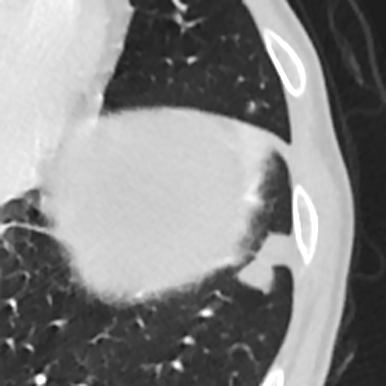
CT of the chest, magnified axial slice, lung window (level -450, width 1500 HU).
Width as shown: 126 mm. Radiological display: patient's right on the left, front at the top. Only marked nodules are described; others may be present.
An irregularly shaped solid nodule is seen in the lung, abutting the pleura; it measures about 23 by 16 mm on this slice. It is of uniform soft-tissue density and hides the vessels within it.